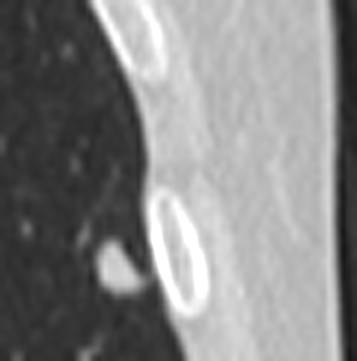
Chest CT, magnified coronal reformat, lung window settings.
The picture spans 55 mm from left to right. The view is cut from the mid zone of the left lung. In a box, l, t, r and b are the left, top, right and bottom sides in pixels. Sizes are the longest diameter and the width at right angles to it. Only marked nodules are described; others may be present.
FINDINGS: A solid lung nodule is seen in the left mid zone; it measures about 9 by 6 mm on this plane. It lies within l=101, t=239, r=146, b=289.
Impression: Mid zone of the left lung: solid lung nodule, 9 mm.